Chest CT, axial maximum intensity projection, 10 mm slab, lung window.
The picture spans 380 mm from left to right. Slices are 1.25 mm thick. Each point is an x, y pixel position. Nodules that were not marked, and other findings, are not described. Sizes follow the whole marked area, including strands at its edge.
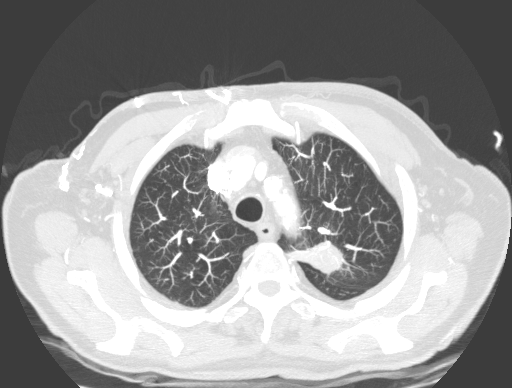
This projection shows a solid lung mass of about 47 by 24 mm in the left lung, posteriorly. Position: (326, 257).